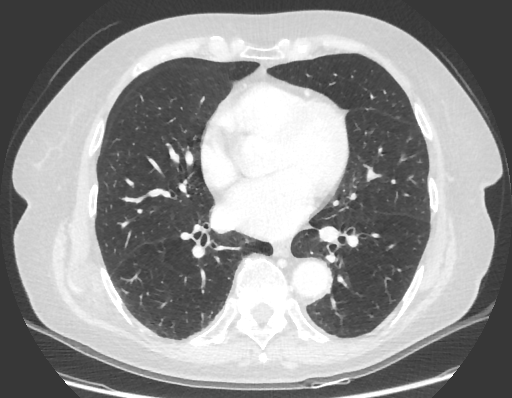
CT of the lungs, three axial slices from top to bottom, lung window.
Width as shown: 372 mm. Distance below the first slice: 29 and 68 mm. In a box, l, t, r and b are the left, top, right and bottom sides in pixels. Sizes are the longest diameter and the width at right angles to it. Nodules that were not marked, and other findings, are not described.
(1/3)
No nodule is marked on this slice.
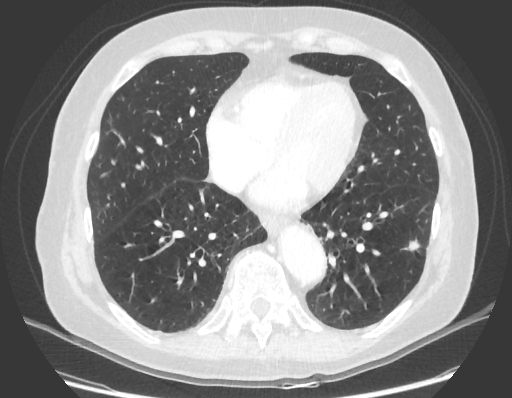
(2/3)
This slice shows a solid nodule of about 10 x 9 mm in the left lower lobe, close to the pleura. It lies within l=409, t=239, r=419, b=251.
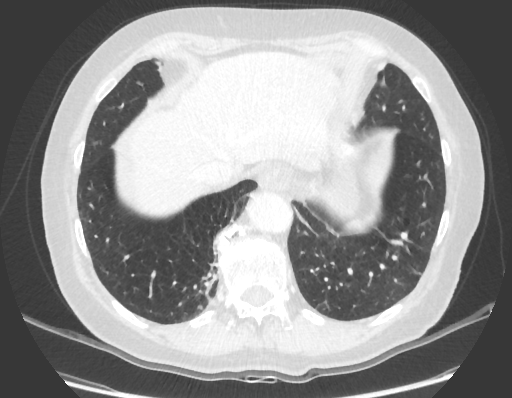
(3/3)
No nodule is marked on this slice.
IMPRESSION: Solid nodule in the left lower lobe, up to 10 mm on these images.